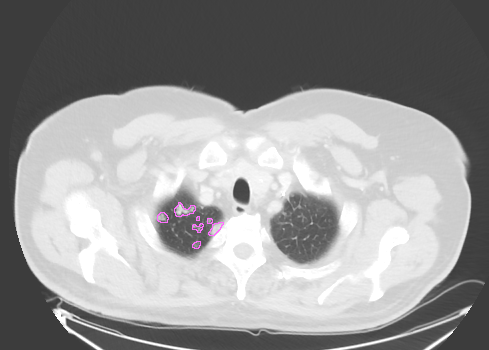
Chest CT, contrast-enhanced, axial image, lung window (level -600, width 1600 HU).
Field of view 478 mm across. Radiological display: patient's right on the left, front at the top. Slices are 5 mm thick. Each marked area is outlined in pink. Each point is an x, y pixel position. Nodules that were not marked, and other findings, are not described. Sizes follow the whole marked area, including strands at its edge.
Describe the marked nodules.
At least seven nodules are seen on this slice. (1) 1.0 x 0.8 cm nodule in the right apical lung, abutting the pleura, at (162, 217). (2) Cluster of touching nodules or irregular nodule, 1.9 x 1.2 cm, in the right apical lung, close to the pleura, at (179, 210). (3) 0.7 x 0.5 cm nodule in the right apical zone, posteriorly, subpleural, at (196, 245). (4) 0.9 x 0.7 cm irregular nodule or cluster of touching nodules in the right apical lung, against the mediastinum or hilum, at (194, 227). (5) Nodule, 0.3 x 0.2 cm, in the right apical lung, surrounded by aerated lung, at (198, 217). (6) 0.4 x 0.4 cm nodule in the apical zone of the right lung, at (209, 220). (7) 1.6 x 0.7 cm nodule in the right apical lung, abutting the mediastinal or hilar structures, at (216, 227).